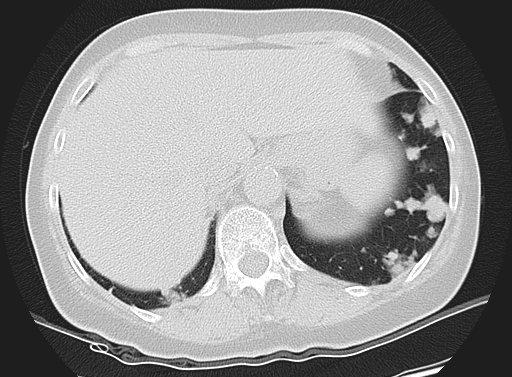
CT of the lungs, an overview slice, then enlarged views.
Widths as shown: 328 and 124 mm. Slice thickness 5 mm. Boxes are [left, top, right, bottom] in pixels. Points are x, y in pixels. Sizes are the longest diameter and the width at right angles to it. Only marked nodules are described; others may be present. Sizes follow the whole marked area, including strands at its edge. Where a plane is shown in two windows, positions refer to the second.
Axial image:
This slice shows at least ten lesions. (1) 0.4 x 0.3 cm nodule in the right lower zone, posterior, abutting the pleura, at (111, 290). (2) 1.9 x 1.1 cm solid nodule in the right lower lobe, posteriorly, within [159, 287, 187, 304]. (3) Nodule, 0.5 x 0.4 cm, in the left lower lung, posteriorly, away from the chest wall, within [360, 246, 366, 252]. (4) Nodule, 0.6 x 0.5 cm, in the lower zone of the left lung, within [385, 209, 394, 216]. (5) Cluster of touching nodules or irregular nodule, 2.5 x 1.9 cm, in the left lower lobe, posteriorly, within [382, 250, 417, 279]. (6) Cluster of touching nodules or irregular nodule, 0.8 x 0.5 cm, in the lower zone of the left lung, within [399, 129, 406, 140]. (7) Nodule, 1.0 x 0.8 cm, in the left lower lung, anterior, within [400, 113, 414, 125]. (8) Solid nodule, 1.1 x 1.0 cm, in the left lower zone, within [407, 146, 420, 162]. (9) Group of merging nodules or irregular mass, 3.4 x 2.6 cm, in the left lower lobe, posterior, within [395, 183, 446, 224]. (10) 2.9 x 1.1 cm solid nodule in the left lower lung, anterior, against the costal pleura, within [416, 93, 440, 136].
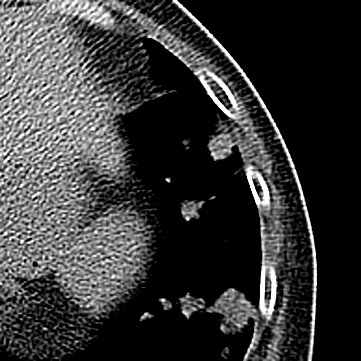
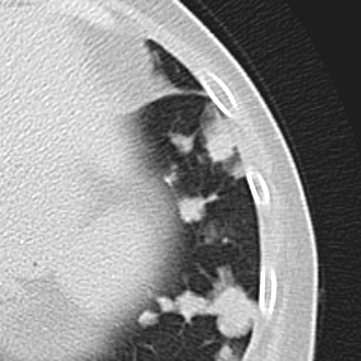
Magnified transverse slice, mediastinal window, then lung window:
At least six lesions are seen on this slice. (1) 0.6 x 0.5 cm nodule, within [140, 313, 157, 327]. (2) 0.8 x 0.5 cm nodule, within [166, 164, 179, 185]. (3) 1.0 x 0.8 cm nodule, within [168, 134, 194, 157]. (4) 1.1 x 1.0 cm solid nodule, within [181, 196, 205, 226]. (5) Group of merging nodules or irregular mass, 3.4 x 2.6 cm, within [158, 264, 254, 341]. (6) Solid nodule, 2.9 x 1.1 cm, in contact with the chest wall pleura, within [198, 99, 243, 178].
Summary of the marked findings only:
These slices show multiple lesions in both lungs.